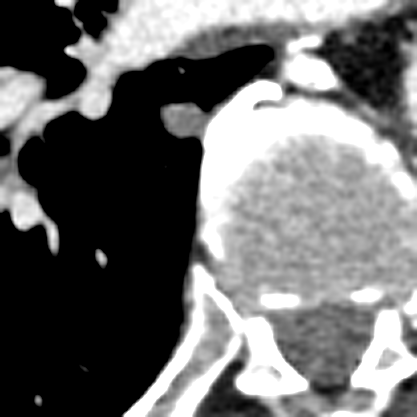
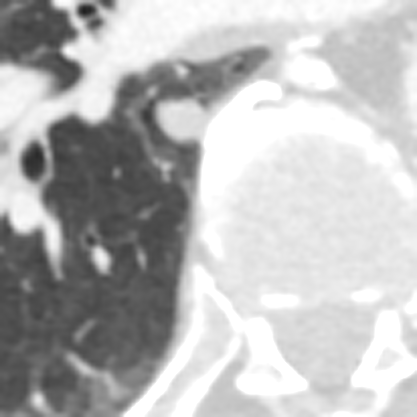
CT of the lungs, multiplanar views of a nodule.
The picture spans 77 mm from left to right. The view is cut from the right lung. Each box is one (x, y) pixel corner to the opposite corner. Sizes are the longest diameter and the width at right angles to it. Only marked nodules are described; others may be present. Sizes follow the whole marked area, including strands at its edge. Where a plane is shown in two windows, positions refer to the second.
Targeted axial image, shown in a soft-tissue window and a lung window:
There is a round solid nodule in the right lung, measuring about 8 mm. It is of uniform soft-tissue density and hides the vessels within it. It lies within (162, 105) to (205, 141).
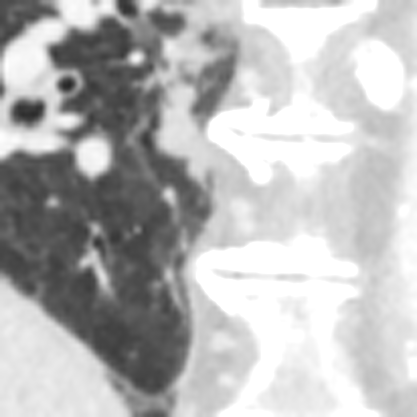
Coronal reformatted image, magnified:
The nodule measures about 16 by 8 mm here. Position: (164, 87) to (218, 172).
Conclusion: Solid nodule in the right lung. It has a volume of about 450 mm³ and a craniocaudal extent of 16 mm.